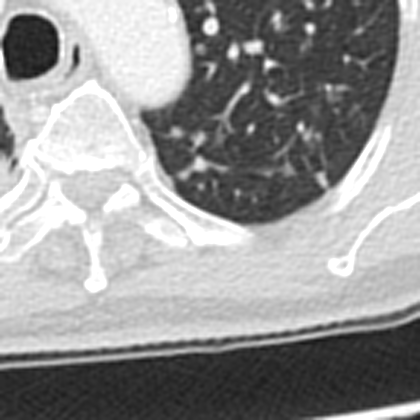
CT of the chest, seven magnified axial slices from top to bottom, lung window (level -450, width 1500 HU).
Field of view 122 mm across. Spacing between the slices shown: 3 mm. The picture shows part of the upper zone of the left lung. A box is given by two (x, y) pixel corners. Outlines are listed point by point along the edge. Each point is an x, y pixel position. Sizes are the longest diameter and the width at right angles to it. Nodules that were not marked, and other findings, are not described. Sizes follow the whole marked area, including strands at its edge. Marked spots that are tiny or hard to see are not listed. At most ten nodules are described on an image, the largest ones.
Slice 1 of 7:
This slice shows at least eight nodules. (1) 4 mm irregular nodule or cluster of touching nodules in the left upper zone, within (172, 128)-(184, 139). (2) Irregular nodule or cluster of touching nodules, 10 x 5 mm, in the left upper lung, within (178, 158)-(209, 180). (3) Solid lung nodule, 5 mm, in the left upper lung, outline (204, 134) (197, 134) (191, 139) (200, 147) (206, 141). (4) Lung nodule, 4 mm, in the left lung, within (196, 45)-(206, 56). (5) Cluster of touching nodules or irregular nodule, 4 mm, in the left lung, within (272, 15)-(281, 28). (6) 3 mm lung nodule in the left lung, within (286, 166)-(293, 177). (7) Lung nodule, 3 mm, in the left lung, within (306, 3)-(314, 10). (8) Lung nodule, 5 mm, in the left lung, abutting the pleura, within (315, 172)-(326, 188).
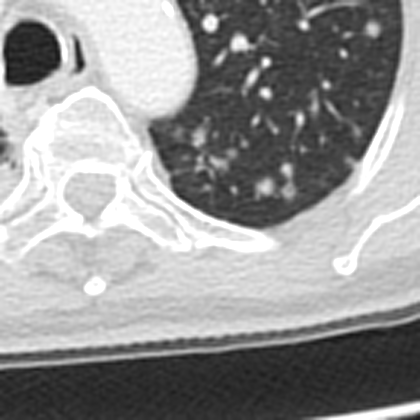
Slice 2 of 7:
At least seven nodules are seen on this slice. (1) Solid lung nodule, 7 x 4 mm, in the left upper lung, outline (207, 128) (201, 128) (193, 135) (196, 147) (206, 141). (2) 6 x 3 mm solid lung nodule in the upper zone of the left lung, within (211, 159)-(229, 171). (3) 6 mm lung nodule in the left lung, peripheral, within (258, 178)-(275, 196). (4) 5 x 3 mm lung nodule in the left lung, peripheral, within (283, 164)-(294, 179). (5) Lung nodule, 5 mm, in the left lung, peripheral, within (281, 184)-(296, 200). (6) Lung nodule, 4 x 2 mm, in the left lung, within (344, 158)-(357, 167). (7) Lung nodule, 6 mm, in the left lung, close to the pleura, outline (371, 21) (365, 27) (365, 33) (376, 40) (381, 36) (381, 25).
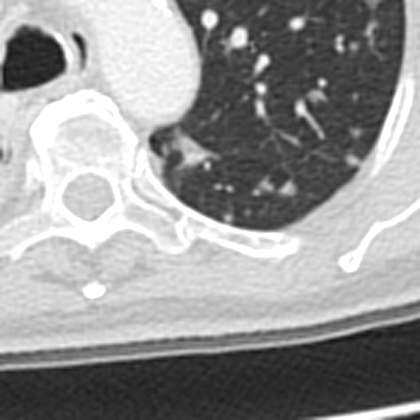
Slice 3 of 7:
This slice shows at least six nodules. (1) Cluster of touching nodules or irregular nodule, 15 x 11 mm, in the left upper zone, outline (172, 144) (174, 149) (182, 148) (187, 154) (187, 160) (179, 170) (199, 168) (207, 158) (222, 159) (220, 155) (185, 137) (179, 130) (178, 138). (2) Lung nodule, 5 mm, in the left lung, close to the pleura, within (261, 178)-(276, 194). (3) 6 mm lung nodule in the left lung, peripheral, outline (299, 187) (289, 182) (280, 193) (284, 197) (293, 197) (299, 193). (4) 5 mm lung nodule in the left lung, away from the chest wall, within (307, 90)-(324, 104). (5) 5 mm lung nodule in the left lung, against the costal pleura, outline (348, 155) (345, 162) (351, 168) (357, 168) (360, 158). (6) Lung nodule, 4 mm, in the left lung, subpleural, within (350, 129)-(361, 139).
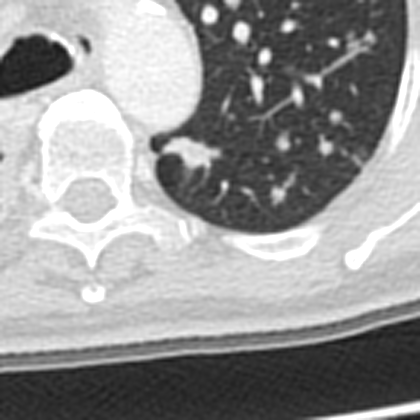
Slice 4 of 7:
This slice shows at least seven nodules. (1) 16 x 9 mm irregular nodule or cluster of touching nodules in the left upper zone, outline (168, 148) (169, 151) (176, 151) (188, 168) (197, 165) (211, 167) (212, 159) (220, 156) (220, 152) (209, 152) (202, 146) (194, 146) (187, 137) (177, 137). (2) 5 mm lung nodule in the left lung, within (272, 190)-(284, 206). (3) Lung nodule, 4 mm, in the left lung, within (277, 138)-(290, 150). (4) 5 x 3 mm cluster of touching nodules or irregular nodule in the left lung, peripheral, within (321, 137)-(333, 154). (5) 4 mm lung nodule in the left lung, within (331, 111)-(343, 124). (6) 3 mm lung nodule in the left lung, within (350, 44)-(359, 49). (7) Lung nodule, 3 mm, in the left lung, within (366, 35)-(375, 43).
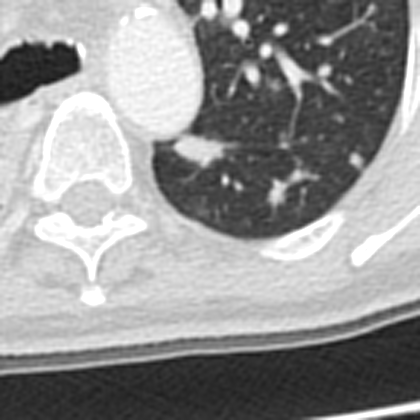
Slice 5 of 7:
This slice shows at least five nodules. (1) Cluster of touching nodules or irregular nodule, 19 x 9 mm, in the upper zone of the left lung, outline (175, 149) (182, 151) (193, 162) (200, 163) (202, 168) (208, 168) (217, 157) (223, 156) (226, 148) (240, 147) (219, 140) (194, 140) (188, 137). (2) Lung nodule, 4 mm, in the left lung, within (270, 82)-(281, 92). (3) Cluster of touching nodules or irregular nodule, 9 x 6 mm, in the left lung, outline (278, 179) (277, 187) (268, 195) (268, 201) (276, 209) (288, 201) (282, 196) (287, 187). (4) Lung nodule, 5 x 3 mm, in the left lung, away from the chest wall, within (318, 65)-(331, 78). (5) 5 mm lung nodule in the left lung, abutting the pleura, outline (354, 152) (350, 156) (350, 164) (354, 168) (362, 168) (364, 160).
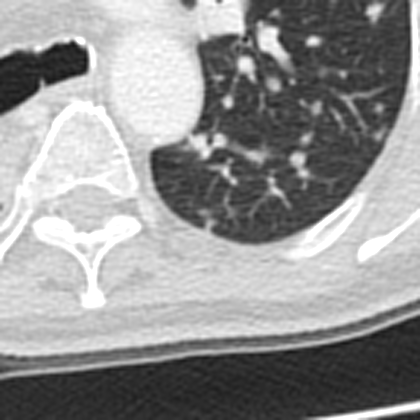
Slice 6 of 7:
At least 11 nodules are seen on this slice. (1) 12 x 9 mm solid lung nodule in the upper zone of the left lung, outline (225, 134) (216, 135) (211, 144) (207, 134) (191, 137) (190, 150) (202, 162) (208, 162) (214, 153) (226, 150) (229, 138). (2) 7 x 5 mm cluster of touching nodules or irregular nodule in the left lung, outline (200, 210) (199, 214) (207, 220) (205, 231) (211, 232) (218, 221) (210, 217) (210, 210). (3) Lung nodule, 4 mm, in the left lung, within (222, 96)-(235, 110). (4) Lung nodule, 7 x 5 mm, in the left lung, within (248, 152)-(267, 170). (5) Lung nodule, 5 mm, in the left lung, surrounded by aerated lung, within (266, 79)-(282, 92). (6) Lung nodule, 6 mm, in the left lung, outline (307, 152) (292, 155) (290, 163) (298, 170) (304, 168) (308, 161). (7) Lung nodule, 6 x 3 mm, in the left lung, surrounded by aerated lung, within (300, 131)-(314, 148). (8) Lung nodule, 6 x 4 mm, in the left lung, away from the chest wall, outline (319, 100) (309, 110) (313, 118) (323, 114) (323, 104). (9) Lung nodule, 4 mm, in the left lung, peripheral, within (374, 102)-(384, 116). (10) Solid lung nodule, 6 x 3 mm, in the left lung, within (373, 124)-(389, 142).
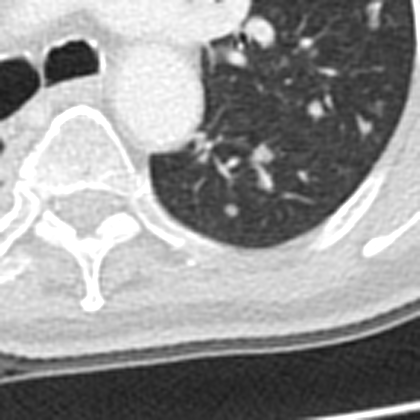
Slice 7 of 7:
This slice shows at least nine nodules. (1) 9 x 7 mm cluster of touching nodules or irregular nodule in the upper zone of the left lung, within (194, 132)-(218, 162). (2) 5 mm lung nodule in the left lung, subpleural, within (225, 204)-(238, 218). (3) Lung nodule, 7 x 5 mm, in the left lung, away from the chest wall, outline (255, 151) (254, 158) (260, 162) (272, 162) (276, 158) (269, 146) (261, 146). (4) Lung nodule, 5 x 3 mm, in the left lung, outline (257, 185) (260, 189) (273, 190) (269, 181) (261, 181). (5) 4 mm lung nodule in the left lung, within (298, 172)-(308, 183). (6) 6 mm lung nodule in the left lung, away from the chest wall, outline (315, 100) (309, 107) (309, 114) (318, 120) (325, 115) (325, 111). (7) 6 x 4 mm solid lung nodule in the left lung, within (357, 117)-(372, 135). (8) Lung nodule, 8 x 5 mm, in the left lung, outline (380, 3) (368, 7) (373, 30) (381, 24) (378, 11) (383, 6). (9) Lung nodule, 4 mm, in the left lung, within (371, 103)-(381, 114).
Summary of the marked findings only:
Multiple pulmonary nodules in the left lung.